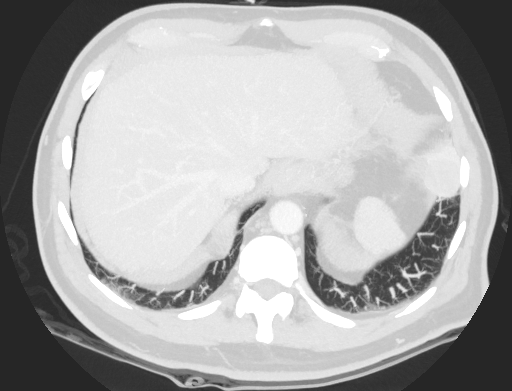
Chest CT, contrast-enhanced, axial MIP over 11 mm, lung window.
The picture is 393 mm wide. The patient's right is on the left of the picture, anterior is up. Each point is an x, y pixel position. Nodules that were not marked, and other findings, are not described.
Description: An oval solid mass is seen in the left lower zone, anterior; it measures about 44 x 32 mm on this projection. Location on the image: (441, 173).
Summary: Solid mass in the lower zone of the left lung, 44 mm.